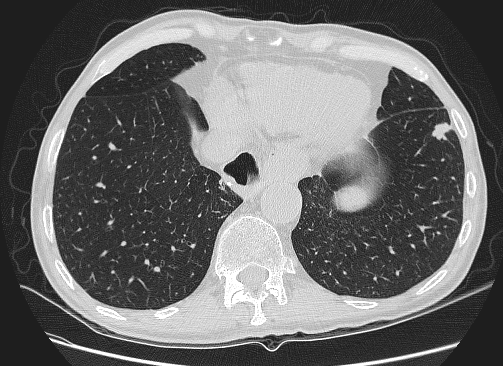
Thoracic CT, axial image, lung window (level -450, width 1500 HU).
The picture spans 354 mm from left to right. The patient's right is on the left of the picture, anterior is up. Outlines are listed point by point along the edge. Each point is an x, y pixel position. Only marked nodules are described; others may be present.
This slice shows a solid nodule of about 1.5 x 1.3 cm in the left lower lung, anterior, in contact with the chest wall pleura. It is of uniform soft-tissue density and hides the vessels within it. Outline: (447, 122) (444, 124) (436, 125) (432, 135) (439, 140) (441, 139) (446, 140) (447, 139) (445, 134) (450, 130) (450, 125).